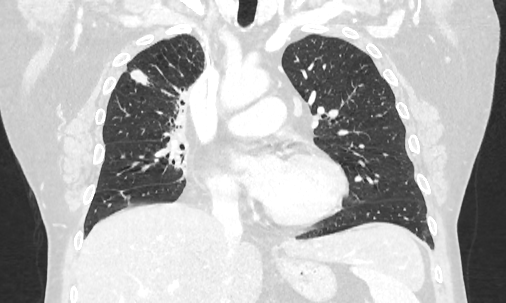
Thoracic CT, contrast-enhanced, coronal reformat, lung window (level -550, width 1400 HU).
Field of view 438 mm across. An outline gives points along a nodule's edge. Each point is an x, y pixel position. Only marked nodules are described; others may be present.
There is a solid nodule in the right upper zone, measuring about 1.9 x 1.1 cm. It is dense throughout, with no ground-glass part. Its edge follows 133,69 131,72 131,76 134,80 140,81 141,83 144,84 149,84 149,82 147,81 146,76 142,71 138,71 137,69.